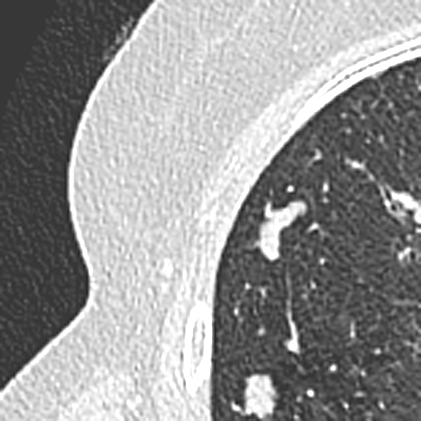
Chest CT, magnified axial image, lung window (level -600, width 1500 HU).
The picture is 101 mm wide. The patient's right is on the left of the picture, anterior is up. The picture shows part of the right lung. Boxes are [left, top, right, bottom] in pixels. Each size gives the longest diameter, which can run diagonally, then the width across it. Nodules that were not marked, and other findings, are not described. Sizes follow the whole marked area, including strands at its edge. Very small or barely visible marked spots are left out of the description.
Findings: There is an irregular nodule or cluster of touching nodules in the right lung, peripheral, measuring about 16 x 8 mm. It is dense throughout, with no ground-glass part. Location on the image: [262, 202, 307, 261].